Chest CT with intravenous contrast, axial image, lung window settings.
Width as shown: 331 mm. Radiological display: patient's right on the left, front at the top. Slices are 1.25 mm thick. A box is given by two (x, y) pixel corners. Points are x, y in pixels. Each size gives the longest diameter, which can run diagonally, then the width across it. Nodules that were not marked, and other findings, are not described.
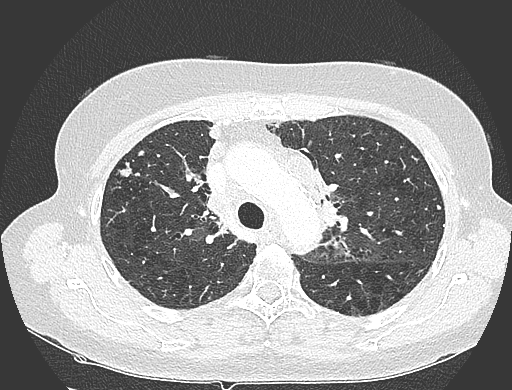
On this image: This slice shows four pulmonary nodules. (1) Nodule, 1.0 x 0.8 cm, in the right upper zone, anteriorly, close to the pleura, within (120, 163)-(132, 177). (2) Nodule, 0.5 x 0.3 cm, in the right upper zone, anteriorly, within (138, 151)-(144, 156). (3) Nodule, 0.9 x 0.8 cm, in the upper zone of the right lung, anteriorly, within (209, 126)-(221, 139). (4) 0.4 x 0.3 cm nodule in the left upper zone, at (439, 208).
IMPRESSION: Four pulmonary nodules in both lungs, the largest 1.0 cm on this slice.